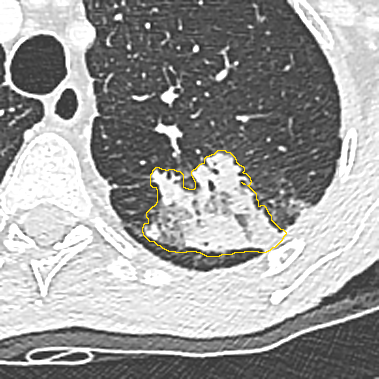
Thoracic CT, enlarged axial slice, lung window.
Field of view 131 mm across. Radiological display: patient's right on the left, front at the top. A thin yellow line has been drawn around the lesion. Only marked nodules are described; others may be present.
This slice shows a lobulated or irregular solid mass of about 5.0 x 3.9 cm in the lung, abutting the pleura.